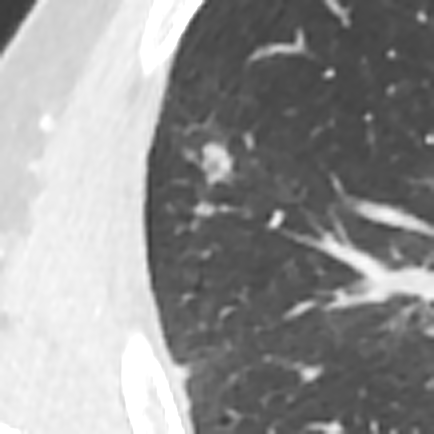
Chest CT, enlarged axial slice, lung window settings.
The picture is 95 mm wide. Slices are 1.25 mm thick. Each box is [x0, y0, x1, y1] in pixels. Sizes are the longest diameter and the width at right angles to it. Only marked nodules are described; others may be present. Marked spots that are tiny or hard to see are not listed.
There is a solid nodule in the lung, measuring about 8 mm. It is larger on the slices above. Its bounding box is [201, 147, 234, 182].